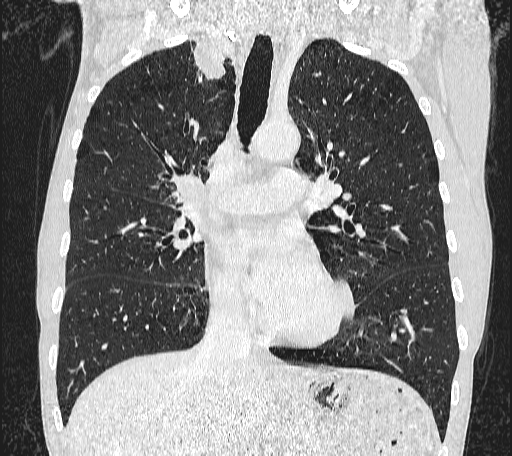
Chest CT, coronal reformat, lung window settings.
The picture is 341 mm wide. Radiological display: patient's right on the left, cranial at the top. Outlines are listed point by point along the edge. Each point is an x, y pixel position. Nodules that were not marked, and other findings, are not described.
A solid nodule is seen in the right apical lung; it measures about 28 x 19 mm on this plane. It is dense throughout, with no ground-glass part. Its outline runs through 196,45 193,49 195,63 205,73 206,78 212,80 225,74 225,68 222,65 224,56 217,51 216,47.